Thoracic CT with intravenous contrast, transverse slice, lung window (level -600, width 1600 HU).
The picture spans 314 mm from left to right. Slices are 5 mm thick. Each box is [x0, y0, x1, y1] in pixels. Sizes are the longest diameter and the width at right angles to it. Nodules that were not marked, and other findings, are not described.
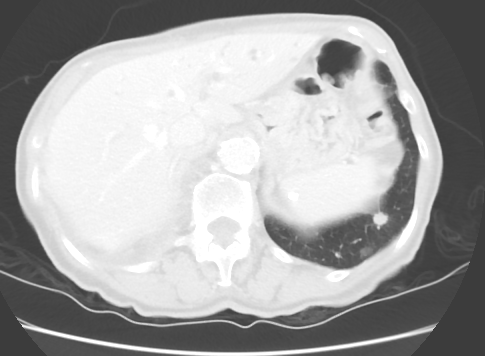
Findings: Two nodules are seen on this slice. (1) Lung nodule, 0.5 x 0.4 cm, in the left basal zone, posteriorly, peripheral, within [335, 251, 341, 258]. (2) 1.2 x 1.0 cm lung nodule in the left basal zone, posterior, within [373, 213, 388, 229].
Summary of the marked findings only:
Multiple pulmonary nodules in the left lung, up to 1.2 cm here.